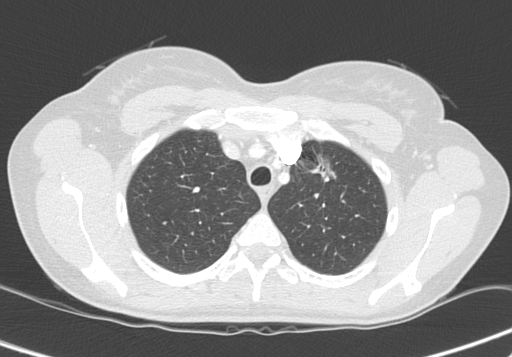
CT of the chest, contrast-enhanced, axial slice, lung window settings.
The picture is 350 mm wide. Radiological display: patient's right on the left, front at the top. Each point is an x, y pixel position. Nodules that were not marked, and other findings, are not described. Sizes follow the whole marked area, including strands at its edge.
Findings: Nodule in the left upper lung, anterior, about 21 by 16 mm. Position: (323, 168).